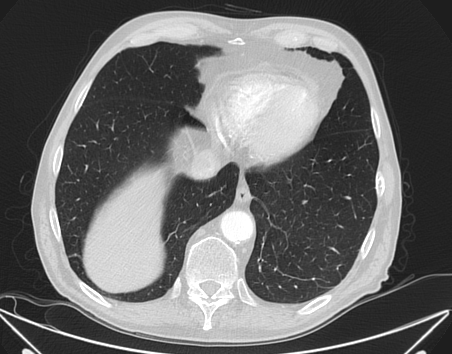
Chest CT, axial image, lung window settings.
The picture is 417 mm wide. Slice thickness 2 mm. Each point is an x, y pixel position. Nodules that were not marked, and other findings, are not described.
{"findings": "There is a lung nodule in the left lower lung, measuring about 6 x 4 mm.", "position": "(304, 202)."}